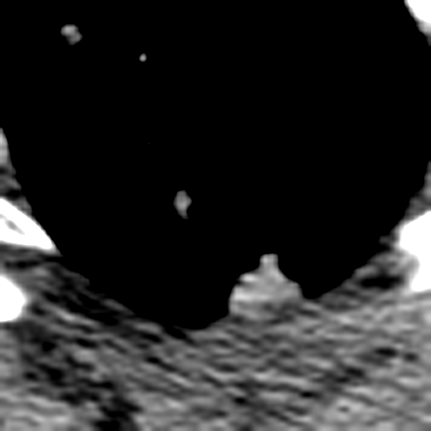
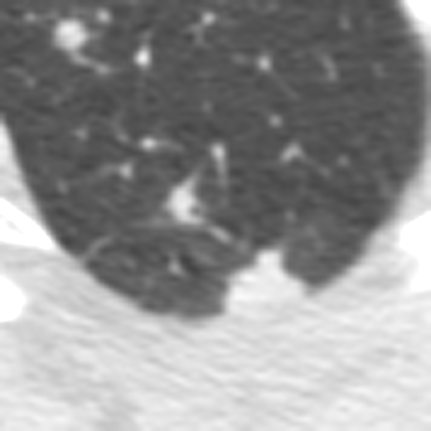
Chest CT, several views of one nodule.
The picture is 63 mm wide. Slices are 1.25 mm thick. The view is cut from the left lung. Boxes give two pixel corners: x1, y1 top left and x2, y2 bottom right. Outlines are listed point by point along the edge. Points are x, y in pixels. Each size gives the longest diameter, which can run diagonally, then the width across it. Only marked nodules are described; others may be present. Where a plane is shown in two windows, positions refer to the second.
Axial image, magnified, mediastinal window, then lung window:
This slice shows three pulmonary nodules. (1) 0.6 x 0.5 cm nodule in the left lung, outline 68,19 54,41 64,56 79,57 91,32 80,20. (2) Solid nodule, 0.6 x 0.4 cm, in the left lung, outline 178,184 170,210 184,225 195,226 197,196 191,185. (3) Solid nodule, 1.2 x 0.9 cm, in the left lung, outline 304,289 269,252 235,275 228,311 254,318 303,303.
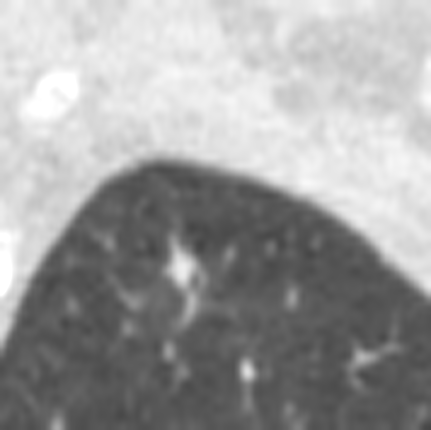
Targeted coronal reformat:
There is a solid nodule in the left lung, measuring about 0.4 x 0.4 cm. Its bounding box is x1=171 y1=258 x2=196 y2=283.
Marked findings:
Three nodules are seen on these slices in the left lung.